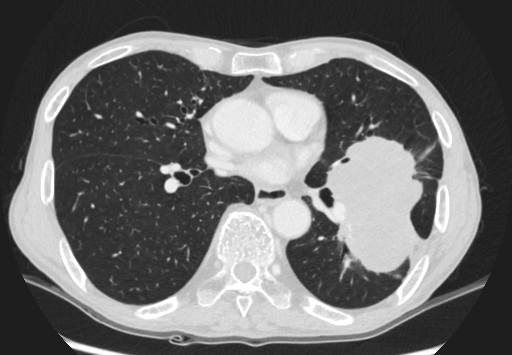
CT of the lungs, contrast-enhanced, an overview slice, then enlarged views.
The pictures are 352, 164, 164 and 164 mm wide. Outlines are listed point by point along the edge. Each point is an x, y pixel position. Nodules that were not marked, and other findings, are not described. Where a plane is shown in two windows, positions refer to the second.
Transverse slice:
Solid lung mass in the mid zone of the left lung, about 94 x 65 mm. Outline: 369,137 350,146 349,161 329,173 327,185 338,238 362,265 383,272 412,260 424,244 410,219 421,184 410,177 416,162 395,141.
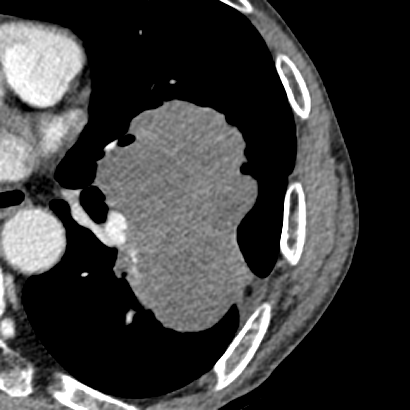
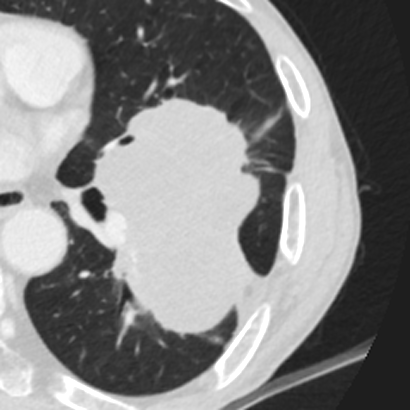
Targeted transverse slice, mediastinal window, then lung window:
The lung mass measures about 94 x 65 mm here. It is of soft-tissue attenuation, about 40 HU. Its edge follows 167,100 134,117 133,141 99,161 95,183 114,275 155,321 192,333 242,312 261,288 238,240 257,181 239,170 249,144 212,107.
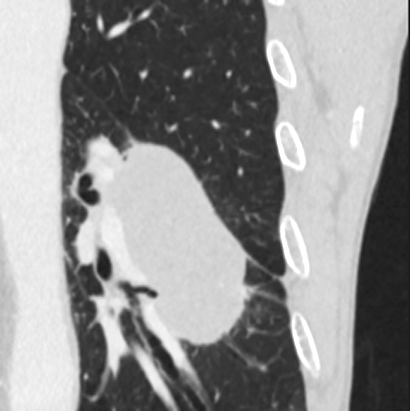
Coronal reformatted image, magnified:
The lung mass measures about 87 x 55 mm here. Its edge follows 135,143 88,212 105,254 128,259 119,276 155,292 144,321 191,345 214,345 244,313 244,262 252,257 187,160 165,145.
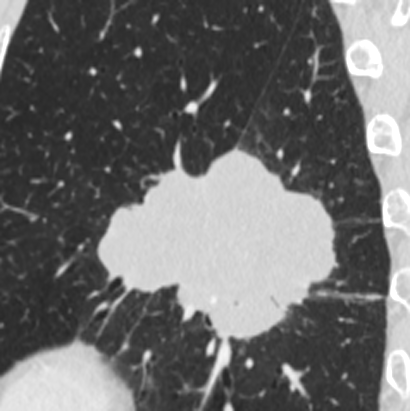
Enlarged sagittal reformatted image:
About 95 x 76 mm here. Its outline runs through 231,148 206,173 157,173 141,203 114,211 98,257 125,287 173,287 221,337 252,337 330,274 334,221 312,193 288,190 261,160.
Summary: Solid lung mass in the left mid zone. It has a volume of about 190 mL and a craniocaudal extent of 82 mm.